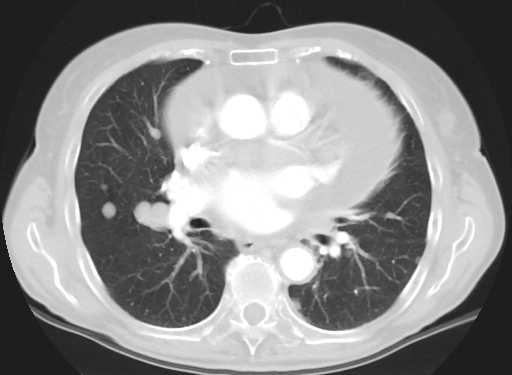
CT of the lungs, contrast-enhanced, transverse slice through the mid lungs, lung window settings.
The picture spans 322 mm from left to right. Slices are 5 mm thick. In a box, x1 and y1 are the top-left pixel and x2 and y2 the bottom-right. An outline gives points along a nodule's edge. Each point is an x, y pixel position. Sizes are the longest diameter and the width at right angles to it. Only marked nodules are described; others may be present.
There are five pulmonary nodules on this slice. (1) Nodule, 0.4 x 0.4 cm, in the right mid lung, surrounded by aerated lung, at (104, 186). (2) Nodule, 1.1 x 0.8 cm, in the right mid lung, away from the chest wall, within x1=102 y1=201 x2=114 y2=218. (3) 2.6 x 2.0 cm solid nodule in the right mid zone, abutting the mediastinal or hilar structures, outline 135,206 134,215 140,223 149,228 168,230 168,207 165,203 157,201 150,206 146,202 140,202. (4) Nodule, 0.7 x 0.5 cm, in the mid zone of the right lung, anteriorly, within x1=152 y1=129 x2=160 y2=139. (5) 1.0 x 0.4 cm nodule in the mid zone of the left lung, posterior, within x1=293 y1=299 x2=301 y2=312.